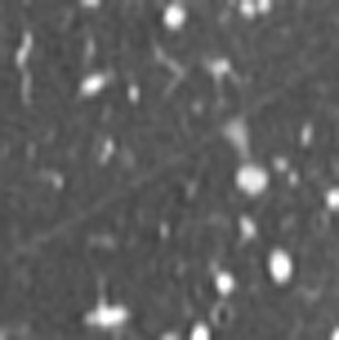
CT of the chest, magnified coronal reformat, lung window settings.
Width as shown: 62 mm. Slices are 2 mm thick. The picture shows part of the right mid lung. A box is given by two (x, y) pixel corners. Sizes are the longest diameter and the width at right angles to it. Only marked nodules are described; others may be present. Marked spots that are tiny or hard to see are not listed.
Findings: There is a lung nodule in the right mid lung, measuring about 0.5 x 0.4 cm. Location on the image: (242, 170)-(263, 191).